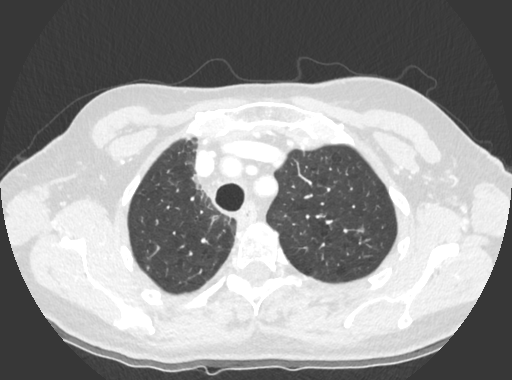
CT of the chest with intravenous contrast, axial slice, lung window settings.
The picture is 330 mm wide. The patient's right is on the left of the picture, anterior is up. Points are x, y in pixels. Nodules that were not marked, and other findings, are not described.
Description: This slice shows two pulmonary nodules. (1) Nodule, 3 mm, in the upper zone of the right lung, posteriorly, subpleural, at (148, 267). (2) Nodule, 5 mm, in the upper zone of the left lung, away from the chest wall, at (361, 229).
Conclusion: Two pulmonary nodules, one in each lung, the largest 5 mm on this slice.